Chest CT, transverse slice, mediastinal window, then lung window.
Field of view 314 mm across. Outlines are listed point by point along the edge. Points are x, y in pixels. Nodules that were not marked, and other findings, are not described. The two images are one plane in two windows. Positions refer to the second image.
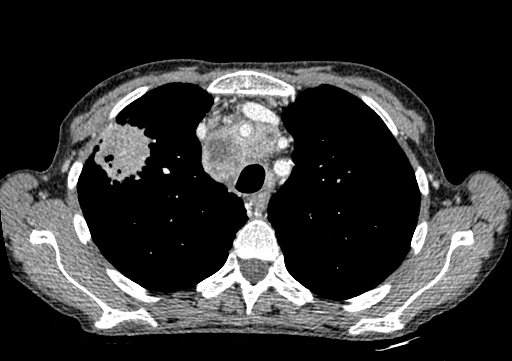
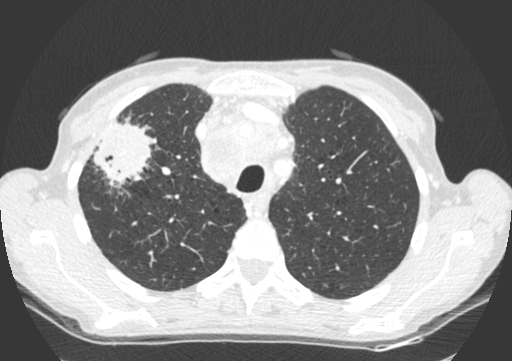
On this image: Solid lung mass in the right upper lobe, in contact with the chest wall pleura, about 40 x 36 mm. Its edge follows 128,119 123,126 115,120 95,157 107,176 119,181 126,177 137,180 149,157 150,139 144,129 131,126.
Impression: Solid lung mass in the right upper lobe, 40 mm.